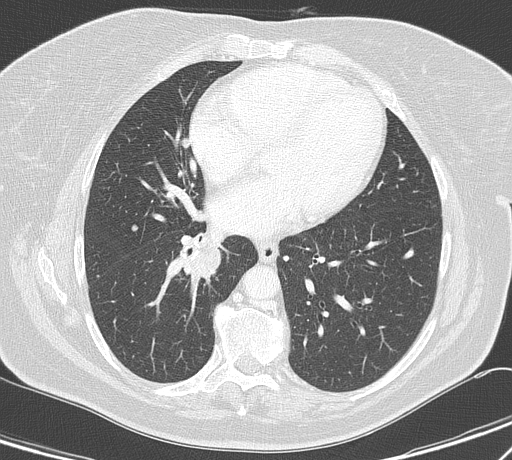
CT of the lungs, axial image, lung window settings.
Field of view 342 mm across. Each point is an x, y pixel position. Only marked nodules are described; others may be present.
This slice shows three pulmonary nodules. (1) Nodule, 3 mm, in the right lung, subpleural, at (98, 276). (2) 6 mm nodule in the right lung, away from the chest wall, at (135, 228). (3) 8 x 6 mm nodule in the right lung, anterior, at (186, 143).